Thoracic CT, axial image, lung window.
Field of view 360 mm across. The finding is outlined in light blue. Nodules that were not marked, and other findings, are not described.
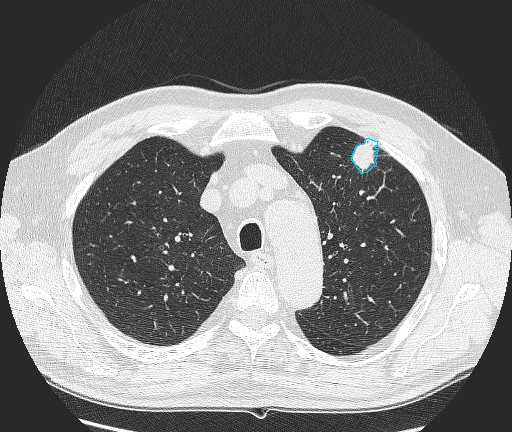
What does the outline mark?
This slice shows a solid nodule of about 24 by 17 mm in the upper zone of the left lung, anteriorly, against the costal pleura.
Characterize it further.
It is of uniform soft-tissue density and hides the vessels within it.